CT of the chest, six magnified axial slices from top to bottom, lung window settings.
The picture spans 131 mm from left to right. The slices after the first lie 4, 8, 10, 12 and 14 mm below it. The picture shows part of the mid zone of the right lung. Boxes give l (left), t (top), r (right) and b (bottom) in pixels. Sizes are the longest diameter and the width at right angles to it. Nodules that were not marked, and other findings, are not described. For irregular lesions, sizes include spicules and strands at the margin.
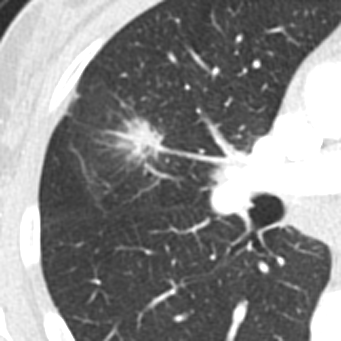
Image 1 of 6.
Solid lung mass in the right mid lung, about 2.0 x 1.3 cm. Location on the image: l=117, t=123, r=167, b=155.
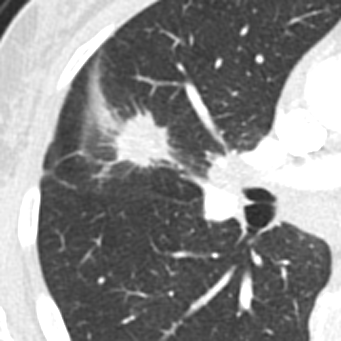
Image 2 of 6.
The lung mass measures about 2.6 x 2.3 cm here. It is of uniform soft-tissue density and hides the vessels within it. Location on the image: l=113, t=112, r=176, b=169.
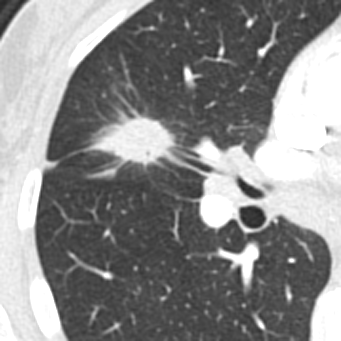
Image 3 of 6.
At this level it is about 3.0 x 1.9 cm. Position: l=95, t=117, r=174, b=165.
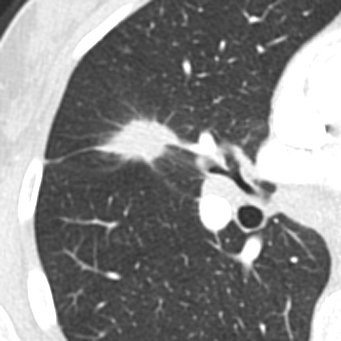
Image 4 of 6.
At this level it is about 3.1 x 1.6 cm. It lies within l=100, t=122, r=180, b=163.
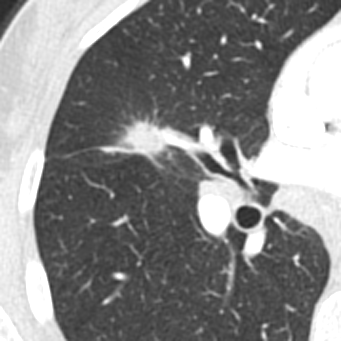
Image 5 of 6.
It measures about 1.5 x 1.2 cm on this slice. Position: l=128, t=124, r=167, b=153.
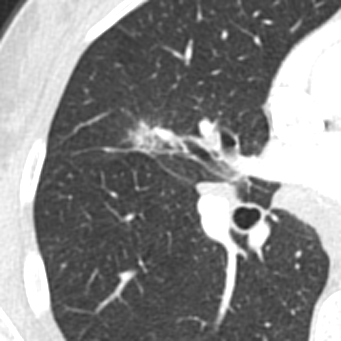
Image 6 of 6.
It measures about 1.1 x 0.9 cm on this slice. It lies within l=128, t=122, r=153, b=148.
Conclusion: Solid lung mass in the right mid zone, up to 3.1 cm on these images. A lung mass over 3 cm is treated as cancer until proven otherwise and usually needs PET/CT and tissue sampling.